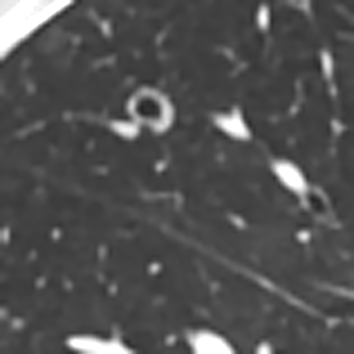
Thoracic CT, enlarged transverse slice, lung window.
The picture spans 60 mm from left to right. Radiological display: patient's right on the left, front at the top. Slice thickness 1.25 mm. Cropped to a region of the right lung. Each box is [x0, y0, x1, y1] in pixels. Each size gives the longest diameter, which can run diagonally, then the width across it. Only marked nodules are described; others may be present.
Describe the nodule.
This slice shows a cystic or cavitary lesion of about 9 by 7 mm in the right lung, surrounded by aerated lung.
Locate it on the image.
It lies within [130, 85, 174, 133].